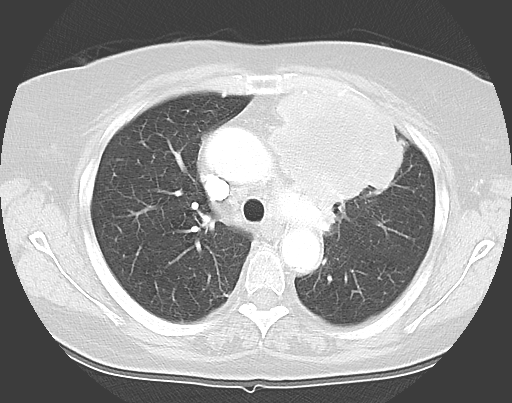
Chest CT, transverse slice, lung window.
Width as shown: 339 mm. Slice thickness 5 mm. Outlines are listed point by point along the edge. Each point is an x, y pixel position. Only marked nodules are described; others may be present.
On this image: There is a solid lung mass in the left lung, anteriorly, measuring about 92 x 78 mm. It is of uniform soft-tissue density and hides the vessels within it. Outline: 288,94 278,104 280,124 271,135 270,144 292,187 334,223 335,202 348,202 370,186 382,191 400,167 404,148 395,137 391,121 363,102.
IMPRESSION: 92 mm solid lung mass in the left lung.